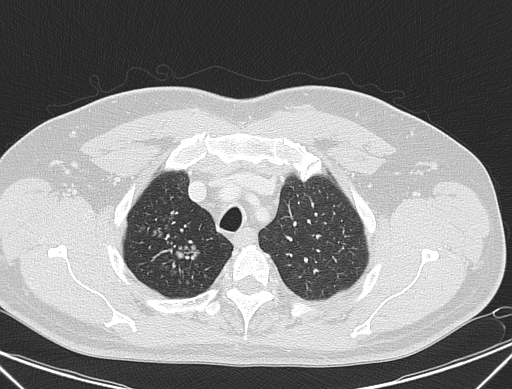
CT of the lungs, contrast-enhanced, an overview slice, then enlarged views.
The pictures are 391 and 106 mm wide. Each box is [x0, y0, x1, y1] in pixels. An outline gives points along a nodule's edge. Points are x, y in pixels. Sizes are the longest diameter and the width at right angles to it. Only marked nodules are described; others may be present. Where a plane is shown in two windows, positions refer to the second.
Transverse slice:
This slice shows at least three nodules. (1) Subsolid lesion, 0.7 x 0.6 cm, in the right upper lobe, surrounded by aerated lung, within [177, 251, 185, 258]. (2) Cluster of touching nodules or irregular nodule, 0.7 x 0.4 cm, in the right upper lobe, away from the chest wall, within [179, 246, 189, 250]. (3) Cluster of touching nodules or irregular nodule, 1.1 x 0.8 cm, in the right upper lobe, away from the chest wall, within [190, 245, 200, 258].
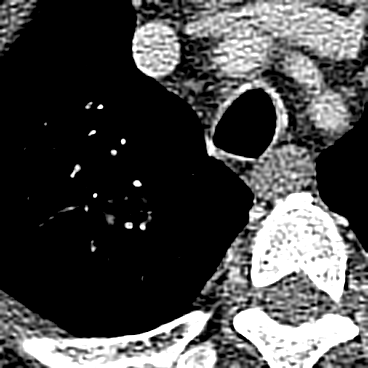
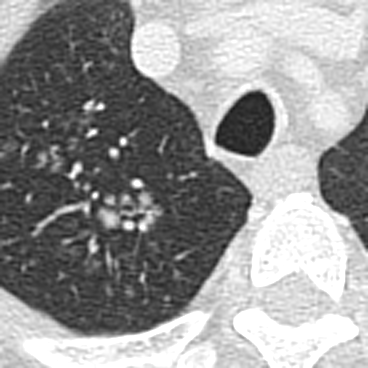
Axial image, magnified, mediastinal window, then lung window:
This slice shows at least three nodules. (1) 0.7 x 0.6 cm subsolid lesion, surrounded by aerated lung, outline 103,208 101,218 104,225 118,228 124,214. (2) 0.8 x 0.4 cm cluster of touching nodules or irregular nodule, surrounded by aerated lung, outline 107,198 108,204 119,203 124,207 134,202 129,195 120,200 113,195. (3) Cluster of touching nodules or irregular nodule, 1.1 x 0.8 cm, surrounded by aerated lung, outline 142,192 137,212 149,207 151,210 144,219 152,227 164,217 164,209 153,197.
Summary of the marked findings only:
Multiple pulmonary nodules in the right lung.